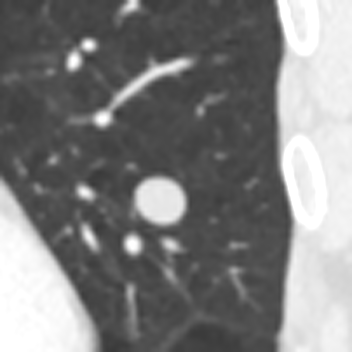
CT of the lungs, targeted coronal reformat, lung window.
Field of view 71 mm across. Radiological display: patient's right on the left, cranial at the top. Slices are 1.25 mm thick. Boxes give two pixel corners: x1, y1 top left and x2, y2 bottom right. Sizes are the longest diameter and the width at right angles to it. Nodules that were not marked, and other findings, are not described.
FINDINGS: This plane shows a solid nodule of about 10 x 8 mm in the lung. It lies within x1=140 y1=178 x2=183 y2=222.
Summary: 10 mm solid nodule in the lung.